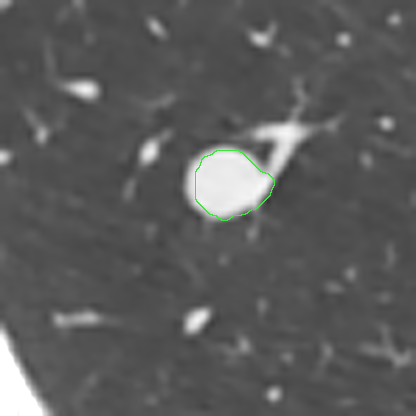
Chest CT, transverse slice, magnified, lung window.
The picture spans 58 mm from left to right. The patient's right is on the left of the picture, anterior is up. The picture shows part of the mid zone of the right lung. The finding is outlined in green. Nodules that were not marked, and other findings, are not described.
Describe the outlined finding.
A solid nodule is seen in the mid zone of the right lung, surrounded by aerated lung; it measures about 11 by 9 mm on this slice.